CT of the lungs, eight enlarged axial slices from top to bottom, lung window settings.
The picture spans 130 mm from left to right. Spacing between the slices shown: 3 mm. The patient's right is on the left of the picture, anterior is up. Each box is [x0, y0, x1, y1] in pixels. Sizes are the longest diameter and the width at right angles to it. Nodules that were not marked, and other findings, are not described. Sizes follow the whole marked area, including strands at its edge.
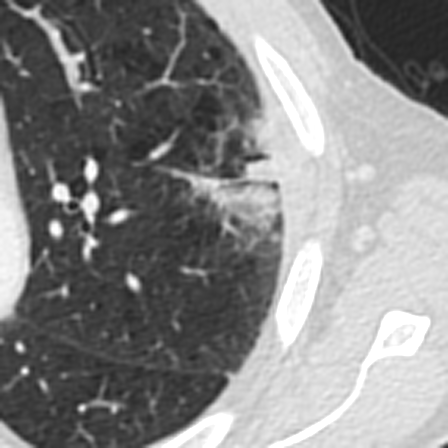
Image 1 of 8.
Solid mass in the lung, about 2.0 x 1.1 cm. Location on the image: [216, 185, 283, 221].
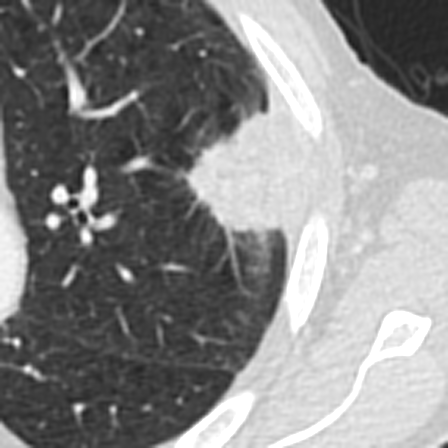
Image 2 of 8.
At this level it is about 5.2 x 3.9 cm. It is of uniform soft-tissue density and hides the vessels within it. It lies within [186, 86, 319, 263].
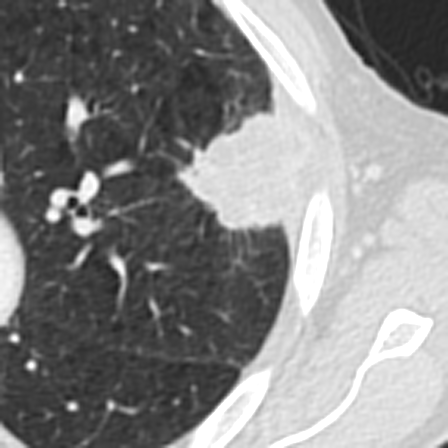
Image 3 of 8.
It measures about 5.4 x 4.1 cm on this slice. Position: [180, 77, 319, 263].
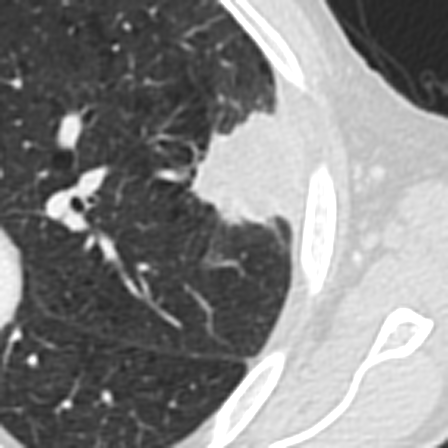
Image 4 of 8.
The mass measures about 4.7 x 3.5 cm here. Location on the image: [189, 77, 306, 239].
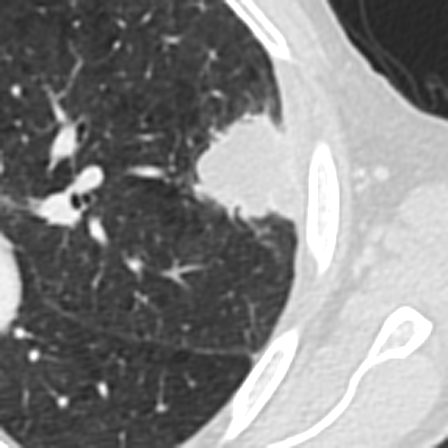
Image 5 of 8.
The mass measures about 3.5 x 3.1 cm here. Position: [195, 116, 303, 221].
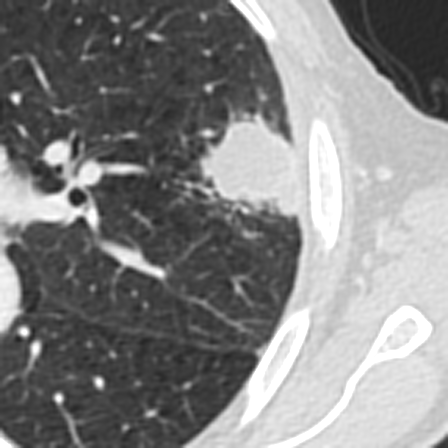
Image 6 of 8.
The mass measures about 3.3 x 2.6 cm here. Location on the image: [201, 113, 303, 215].
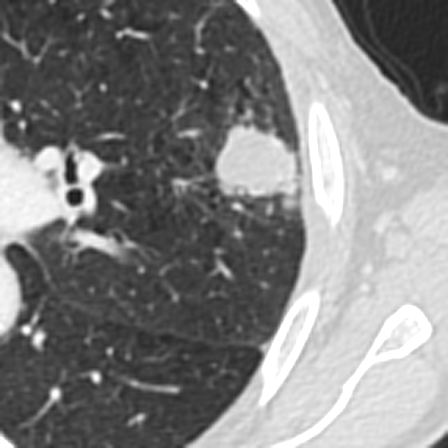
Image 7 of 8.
At this level it is about 2.6 x 2.2 cm. Its bounding box is [217, 127, 298, 196].
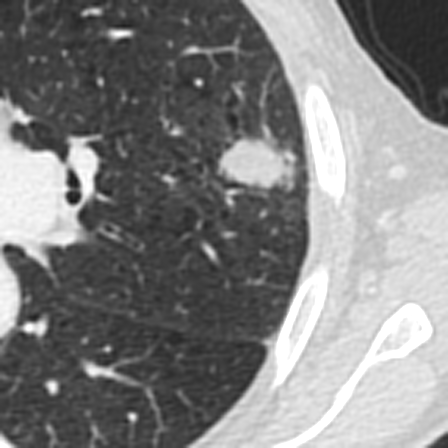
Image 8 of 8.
At this level it is about 2.2 x 1.4 cm. Location on the image: [222, 141, 297, 187].
Impression: Solid mass in the lung, up to 5.4 cm on these images.